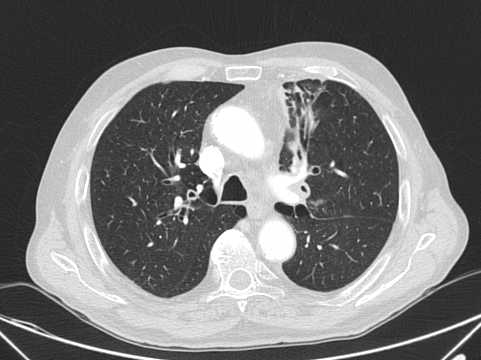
CT of the chest, series of six axial images, cranial to caudal, lung window (level -500, width 1500 HU).
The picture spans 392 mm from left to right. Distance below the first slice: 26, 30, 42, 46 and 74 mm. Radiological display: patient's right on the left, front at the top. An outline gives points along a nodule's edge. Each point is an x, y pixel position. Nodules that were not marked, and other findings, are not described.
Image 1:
No marked nodule on this slice.
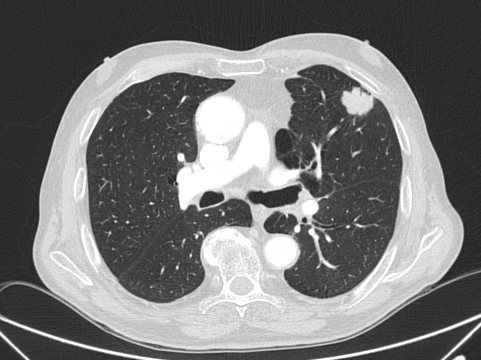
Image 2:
Solid mass in the left lung, anteriorly, about 26 x 21 mm. It is larger on the slices below. Its edge follows 344,92 343,103 347,106 350,112 354,113 357,111 361,113 371,107 371,96 367,96 364,93 360,96 358,88 354,88 351,94.
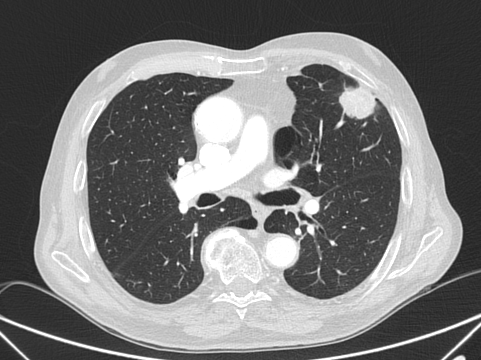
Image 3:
About 29 x 23 mm here. Outline: 340,97 340,102 344,107 344,111 347,114 351,113 359,118 370,113 374,105 374,97 359,89 347,91 346,89.
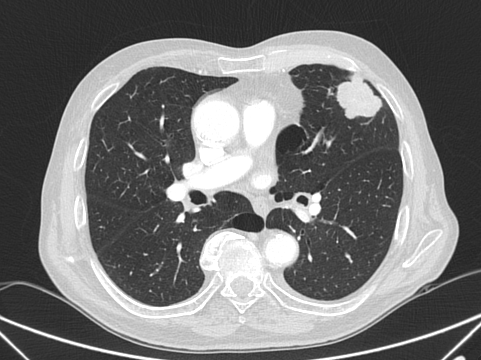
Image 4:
The mass measures about 38 x 36 mm here. It is dense throughout, with no ground-glass part. Its outline runs through 354,75 351,83 339,87 338,100 347,109 349,118 355,115 372,116 381,101 362,83 360,75.
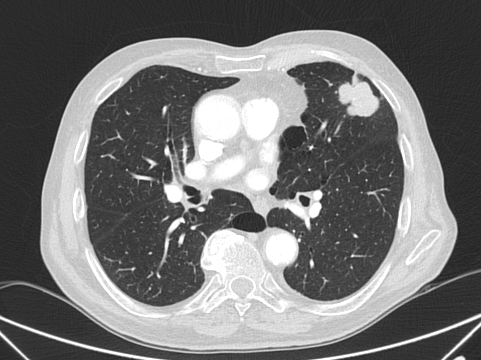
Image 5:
About 34 x 28 mm here. Outline: 343,85 340,88 340,96 343,102 352,102 354,107 349,109 350,113 365,116 375,111 377,100 365,83 355,88.
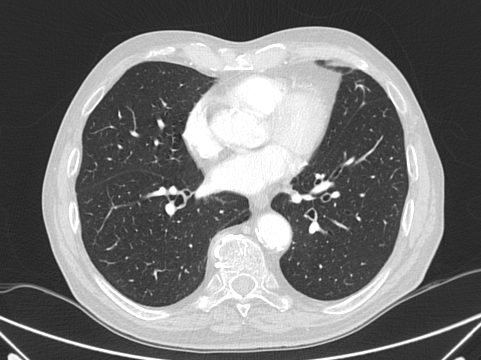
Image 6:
No nodule is marked on this slice.
Conclusion: Solid mass in the left lung. It is 38 x 36 mm at its widest and spans 33 mm craniocaudally. A lung mass over 3 cm is treated as cancer until proven otherwise and usually needs PET/CT and tissue sampling.